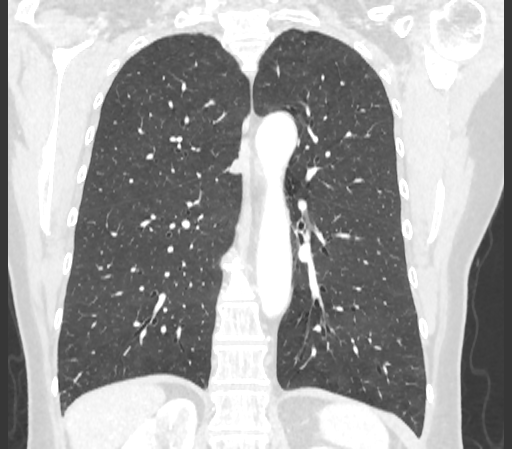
Chest CT, coronal reformatted image, lung window (level -600, width 1500 HU).
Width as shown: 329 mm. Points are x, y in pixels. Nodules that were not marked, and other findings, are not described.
Findings: Oval solid lesion in the lung, about 10 by 8 mm. It is of uniform soft-tissue density and hides the vessels within it. It lies at (235, 169).
IMPRESSION: Solid lesion in the lung, 10 mm.